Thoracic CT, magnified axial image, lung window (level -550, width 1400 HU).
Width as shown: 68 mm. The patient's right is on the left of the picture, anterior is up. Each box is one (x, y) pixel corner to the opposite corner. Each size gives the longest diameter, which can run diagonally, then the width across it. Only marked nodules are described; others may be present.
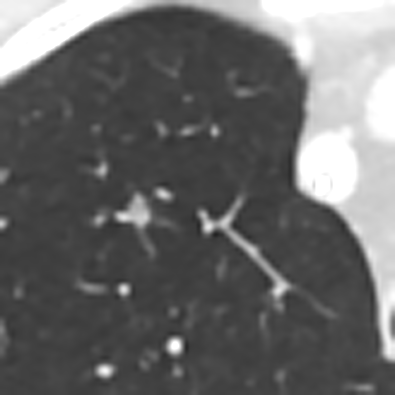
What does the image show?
A solid nodule is seen in the lung, surrounded by aerated lung; it measures about 7 x 5 mm on this slice.
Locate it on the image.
Position: (125, 193) to (153, 230).